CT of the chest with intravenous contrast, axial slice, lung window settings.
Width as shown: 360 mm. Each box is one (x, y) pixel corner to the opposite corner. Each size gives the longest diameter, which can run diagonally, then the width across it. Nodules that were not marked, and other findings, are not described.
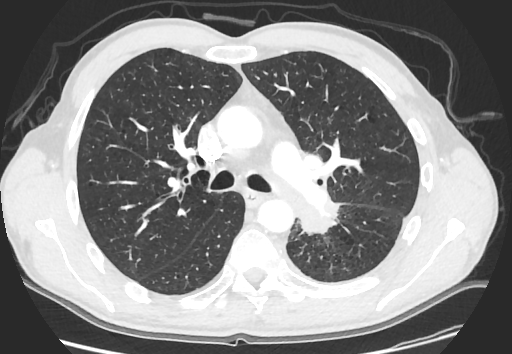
- Findings: This slice shows a solid mass of about 3.1 x 2.3 cm in the left lung, posteriorly.
- Position: (297, 197) to (339, 235).